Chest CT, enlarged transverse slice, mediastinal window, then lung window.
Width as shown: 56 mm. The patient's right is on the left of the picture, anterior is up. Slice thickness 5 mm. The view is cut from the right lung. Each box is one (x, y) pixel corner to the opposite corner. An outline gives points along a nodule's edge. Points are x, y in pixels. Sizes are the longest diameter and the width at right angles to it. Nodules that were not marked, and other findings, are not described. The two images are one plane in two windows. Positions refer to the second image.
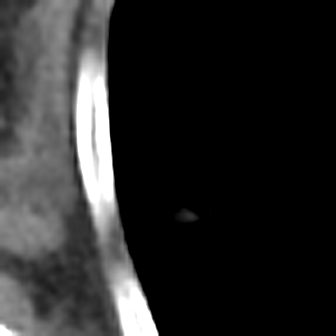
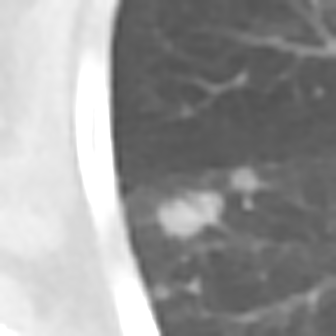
This slice shows four pulmonary nodules. (1) Lung nodule, 4 mm, in the right lung, in contact with the chest wall pleura, within (150, 282) to (171, 302). (2) 12 by 8 mm lung nodule in the right lung, close to the pleura, outline 222,197 209,191 169,197 159,207 159,235 194,241 222,222. (3) 3 mm lung nodule in the right lung, subpleural, within (191, 275) to (204, 291). (4) Lung nodule, 6 mm, in the right lung, surrounded by aerated lung, within (229, 163) to (265, 195).